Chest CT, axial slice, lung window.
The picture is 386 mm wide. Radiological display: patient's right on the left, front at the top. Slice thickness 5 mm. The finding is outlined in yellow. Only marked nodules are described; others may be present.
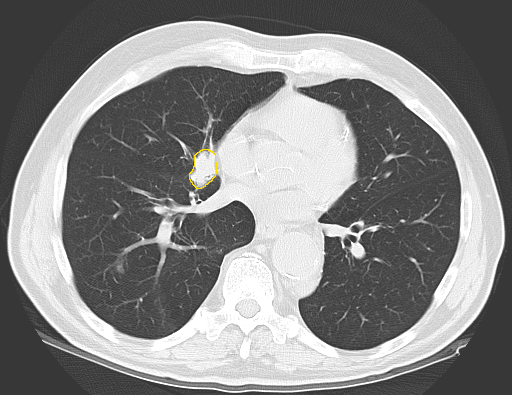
FINDINGS: There is a solid mass in the right lung, measuring about 29 x 18 mm. It is dense throughout, with no ground-glass part.